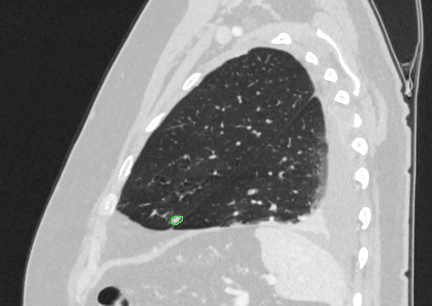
CT of the lungs, sagittal reformat, lung window (level -450, width 1500 HU).
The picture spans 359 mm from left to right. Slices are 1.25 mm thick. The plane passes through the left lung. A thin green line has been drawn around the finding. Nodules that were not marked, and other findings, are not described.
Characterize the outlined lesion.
There is a solid nodule in the basal zone of the left lung, measuring about 0.9 x 0.5 cm.